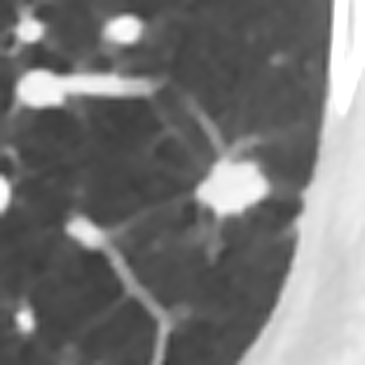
CT of the chest, targeted axial slice, lung window.
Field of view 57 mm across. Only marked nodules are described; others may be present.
{"findings": "A solid nodule is seen in the lung, subpleural; it measures about 13 by 10 mm on this slice.", "appearance": "It is dense throughout, with no ground-glass part.", "impression": "Solid nodule in the lung, 13 mm."}